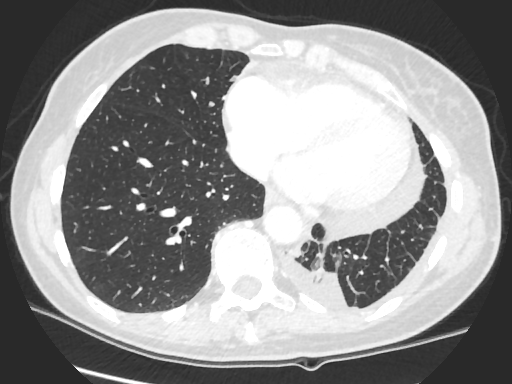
CT of the lungs, contrast-enhanced, axial image, lung window settings.
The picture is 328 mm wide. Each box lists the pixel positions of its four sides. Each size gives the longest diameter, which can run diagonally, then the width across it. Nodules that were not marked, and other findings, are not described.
There is a lung nodule in the right lower lung, anteriorly, measuring about 4 mm. Its bounding box is left=209, top=101, right=215, bottom=106.